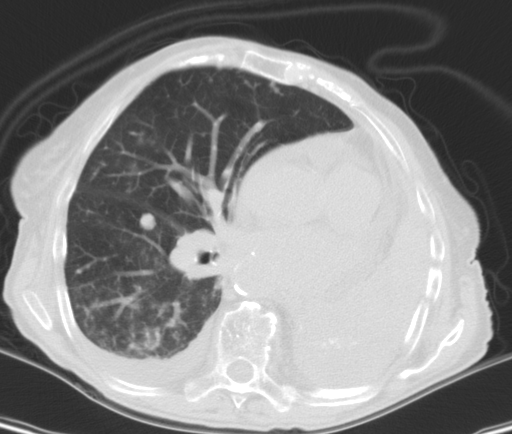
Thoracic CT, non-contrast, axial slice, lung window.
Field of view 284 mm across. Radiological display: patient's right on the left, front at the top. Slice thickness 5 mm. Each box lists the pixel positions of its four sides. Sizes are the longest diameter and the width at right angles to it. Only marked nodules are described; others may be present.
- Findings: Two nodules are seen on this slice. (1) 0.4 x 0.3 cm pulmonary nodule in the right lung, close to the pleura, within left=75, top=267, right=81, bottom=272. (2) Pulmonary nodule, 1.2 x 1.1 cm, in the right lung, away from the chest wall, within left=139, top=212, right=156, bottom=231.